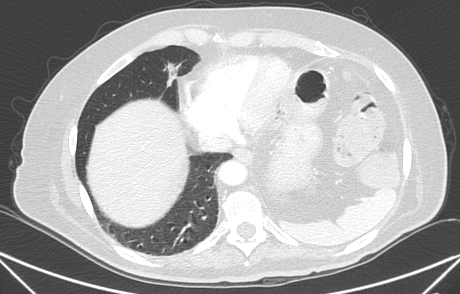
Chest CT, axial image, lung window.
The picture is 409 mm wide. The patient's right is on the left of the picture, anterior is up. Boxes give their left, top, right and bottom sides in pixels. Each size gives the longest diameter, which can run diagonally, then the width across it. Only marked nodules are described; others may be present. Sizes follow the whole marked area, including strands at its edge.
{"findings": "Cluster of touching nodules or irregular nodule in the right basal lung, anterior, about 26 by 14 mm.", "position": "left=163, top=62, right=181, bottom=88."}